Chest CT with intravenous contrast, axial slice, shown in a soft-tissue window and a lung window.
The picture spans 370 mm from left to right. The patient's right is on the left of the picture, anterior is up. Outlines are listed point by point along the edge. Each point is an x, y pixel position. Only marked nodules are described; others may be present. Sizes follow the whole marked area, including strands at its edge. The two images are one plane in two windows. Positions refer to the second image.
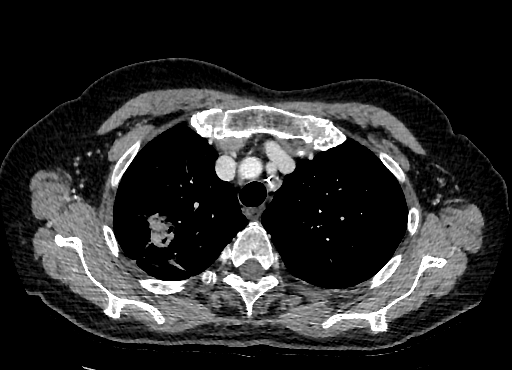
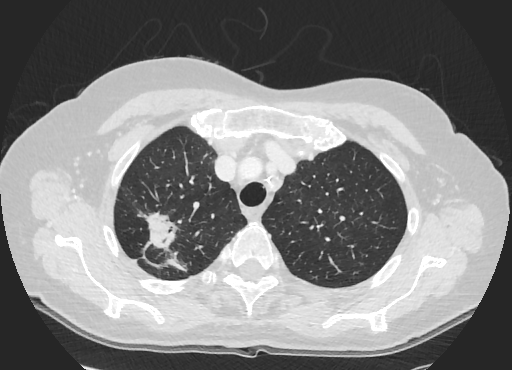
Solid mass in the right upper zone, about 55 x 36 mm. Outline: 137,214 149,228 141,258 157,269 172,266 188,270 179,252 171,250 176,233 181,231 176,223 161,211. A lung mass over 3 cm is treated as cancer until proven otherwise and usually needs PET/CT and tissue sampling.